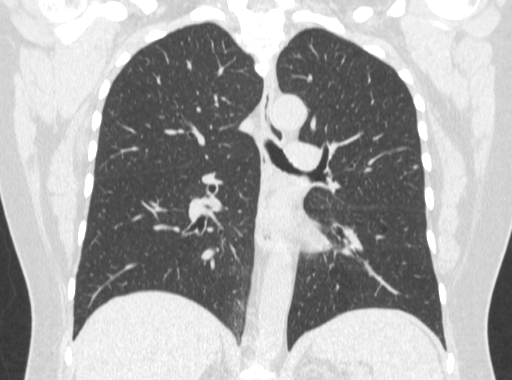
Thoracic CT, coronal reconstruction, lung window (level -600, width 1500 HU).
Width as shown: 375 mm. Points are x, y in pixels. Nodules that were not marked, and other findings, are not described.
FINDINGS: A nodule is seen in the left mid lung; it measures about 0.4 x 0.3 cm on this plane. It lies at (416, 166).
Conclusion: Nodule in the left mid zone, 0.4 cm in average diameter.